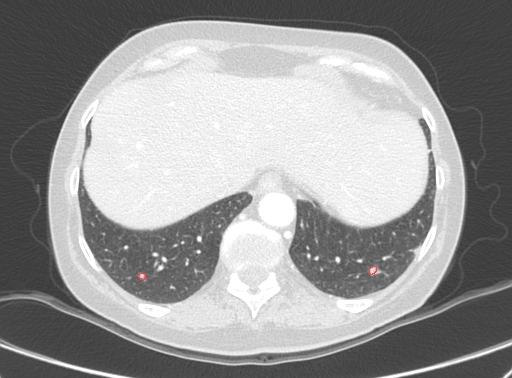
CT of the chest with intravenous contrast, axial image, lung window (level -600, width 1600 HU).
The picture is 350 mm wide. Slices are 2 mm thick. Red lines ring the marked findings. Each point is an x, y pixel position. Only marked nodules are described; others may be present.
Description: This slice shows two pulmonary nodules. (1) 4 mm pulmonary nodule in the right lower lung, posteriorly, at (142, 276). (2) 5 mm solid pulmonary nodule in the left lower lobe, posterior, at (372, 270).
Conclusion: Multiple pulmonary nodules in both lungs, up to 5 mm here.